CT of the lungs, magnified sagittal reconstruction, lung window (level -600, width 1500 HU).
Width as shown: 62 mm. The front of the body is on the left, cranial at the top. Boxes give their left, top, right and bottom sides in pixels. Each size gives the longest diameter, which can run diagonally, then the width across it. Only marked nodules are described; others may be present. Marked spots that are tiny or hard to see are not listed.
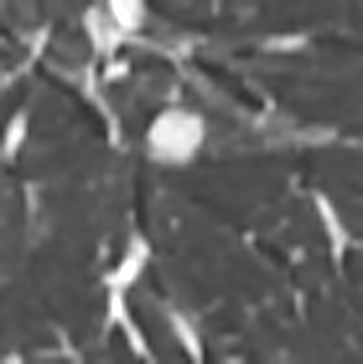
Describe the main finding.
There is a solid nodule in the lung, measuring about 10 x 8 mm.
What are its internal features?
It is dense throughout, with no ground-glass part.
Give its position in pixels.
Location on the image: left=150, top=109, right=206, bottom=152.